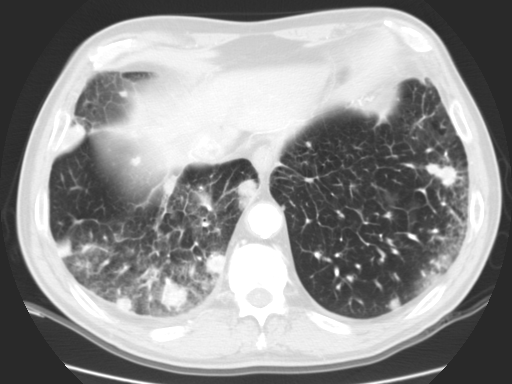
Chest CT, contrast-enhanced, transverse slice, lung window.
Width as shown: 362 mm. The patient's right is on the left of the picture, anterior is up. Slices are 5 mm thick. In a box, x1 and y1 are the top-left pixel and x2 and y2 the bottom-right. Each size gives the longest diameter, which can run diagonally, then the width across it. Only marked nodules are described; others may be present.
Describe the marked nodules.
Seven nodules are seen on this slice. (1) Solid nodule, 1.4 x 1.2 cm, in the basal zone of the right lung, posteriorly, within x1=58 y1=238 x2=73 y2=255. (2) Nodule, 1.2 x 0.8 cm, in the basal zone of the right lung, posterior, in contact with the chest wall pleura, within x1=117 y1=297 x2=132 y2=307. (3) Solid nodule, 2.3 x 2.0 cm, in the lower zone of the right lung, posteriorly, within x1=161 y1=278 x2=187 y2=307. (4) 1.6 x 1.4 cm nodule in the right basal lung, posteriorly, within x1=207 y1=253 x2=224 y2=273. (5) 2.3 x 1.2 cm nodule, within x1=239 y1=179 x2=257 y2=209. (6) Nodule, 1.1 x 0.7 cm, in the left basal zone, posterior, against the costal pleura, within x1=389 y1=297 x2=401 y2=309. (7) Nodule, 2.4 x 1.5 cm, in the left basal zone, peripheral, within x1=426 y1=164 x2=456 y2=188.